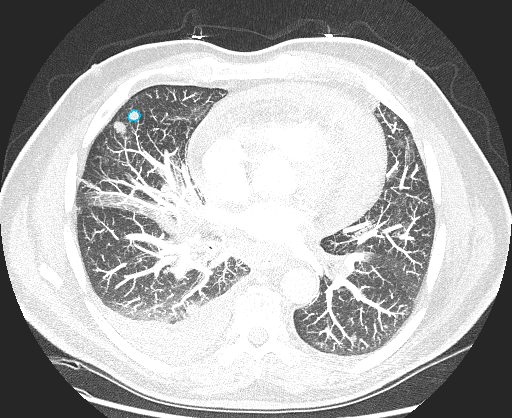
Chest CT, axial MIP over 10 mm, lung window (level -500, width 1500 HU).
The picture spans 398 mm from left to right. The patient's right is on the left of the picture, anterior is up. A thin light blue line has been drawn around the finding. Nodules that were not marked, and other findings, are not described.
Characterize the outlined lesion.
There is a solid nodule in the right lung, anteriorly, measuring about 8 mm.